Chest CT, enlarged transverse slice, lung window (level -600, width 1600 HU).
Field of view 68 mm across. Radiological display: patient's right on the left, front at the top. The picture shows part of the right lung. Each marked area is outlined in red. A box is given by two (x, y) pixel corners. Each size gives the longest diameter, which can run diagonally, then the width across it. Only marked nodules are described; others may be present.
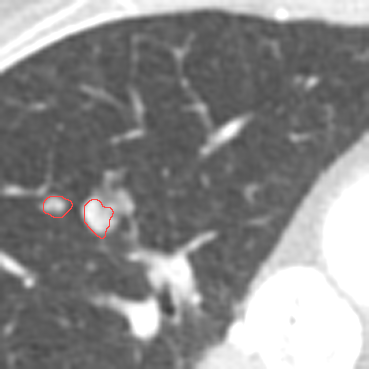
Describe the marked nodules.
This slice shows two pulmonary nodules. (1) Pulmonary nodule, 4 mm, in the right lung, away from the chest wall, within (45, 198)-(70, 215). (2) Solid pulmonary nodule, 7 x 5 mm, in the right lung, within (86, 201)-(111, 236).